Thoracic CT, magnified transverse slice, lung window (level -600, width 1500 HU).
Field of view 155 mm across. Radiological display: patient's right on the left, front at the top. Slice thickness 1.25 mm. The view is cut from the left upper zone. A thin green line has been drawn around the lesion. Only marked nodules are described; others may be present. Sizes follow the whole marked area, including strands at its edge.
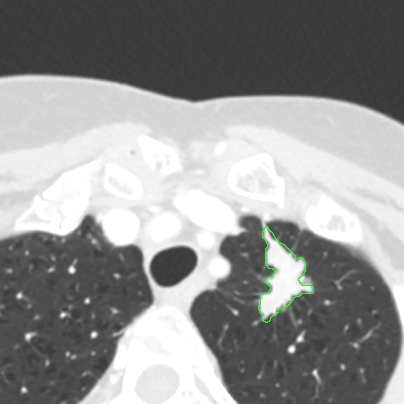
Findings: An irregularly shaped solid mass is seen in the upper zone of the left lung; it measures about 35 by 20 mm on this slice.
IMPRESSION: Left upper lung: solid mass, 35 mm.